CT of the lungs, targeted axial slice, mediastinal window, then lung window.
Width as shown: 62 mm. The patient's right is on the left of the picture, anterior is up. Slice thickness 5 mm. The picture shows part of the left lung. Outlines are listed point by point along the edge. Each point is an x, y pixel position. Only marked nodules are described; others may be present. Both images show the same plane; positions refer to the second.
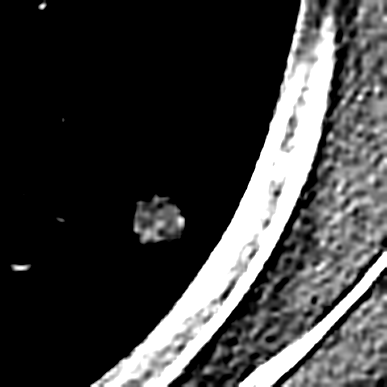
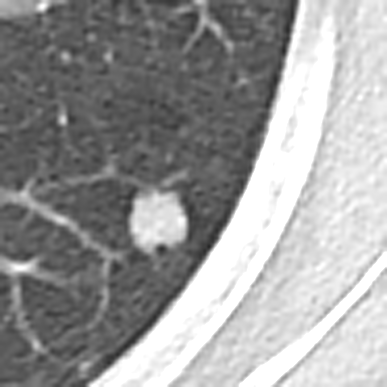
This slice shows a pulmonary nodule of about 11 by 10 mm in the left lung, close to the pleura. Outline: 147,192 133,203 129,230 145,251 171,253 186,243 190,214 170,193.